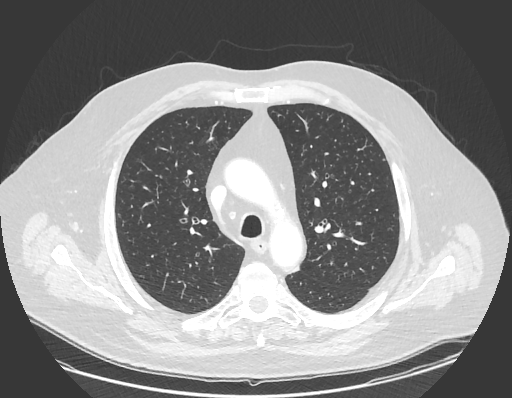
Chest CT, contrast-enhanced, series of four axial images, cranial to caudal, lung window.
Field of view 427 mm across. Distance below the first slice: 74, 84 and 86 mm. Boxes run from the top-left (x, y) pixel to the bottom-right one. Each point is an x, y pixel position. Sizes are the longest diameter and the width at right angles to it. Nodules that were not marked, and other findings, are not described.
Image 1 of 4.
A nodule is seen in the left upper lung, anterior, in contact with the chest wall pleura; it measures about 3 mm on this slice. Location on the image: (384, 159).
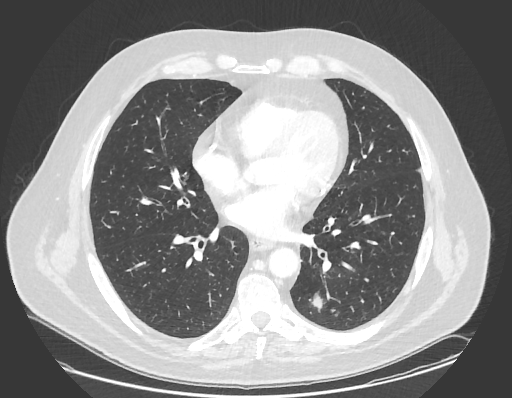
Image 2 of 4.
This slice shows three pulmonary nodules. (1) Solid nodule, 17 x 9 mm, in the left lung, posteriorly, within (312, 292) to (322, 312). (2) 5 x 3 mm nodule in the left lung, posterior, at (332, 310). (3) Nodule, 3 mm, in the left lung, posterior, at (336, 315).
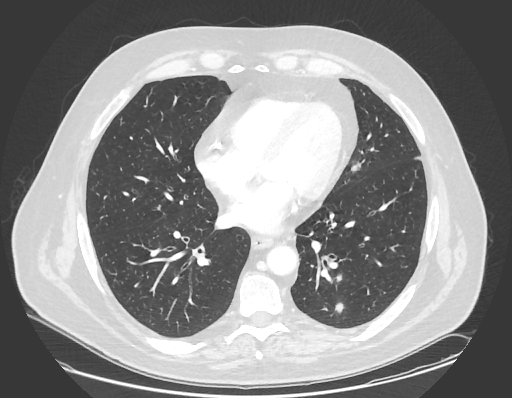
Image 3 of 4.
There are three pulmonary nodules on this slice. (1) Solid nodule, 7 x 5 mm, in the left lower lobe, posteriorly, at (339, 278). (2) 9 x 6 mm solid nodule in the left lower lobe, posteriorly, within (336, 303) to (343, 313). (3) Solid nodule, 9 x 7 mm, in the left lower zone, within (352, 162) to (360, 171).
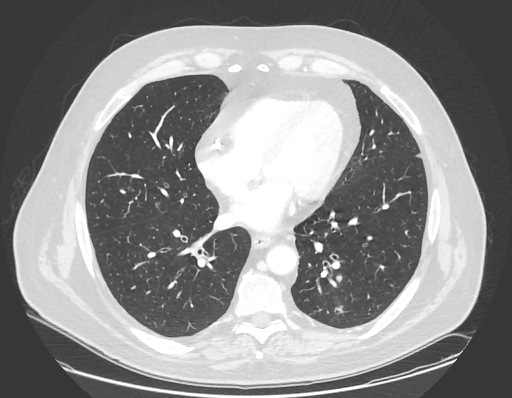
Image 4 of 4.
There are two pulmonary nodules on this slice. (1) 6 mm solid nodule in the left lower lobe, posterior, within (336, 276) to (342, 282). (2) 5 mm solid nodule in the left lower lobe, posterior, at (341, 308).
Summary: These slices show multiple nodules in the left lung.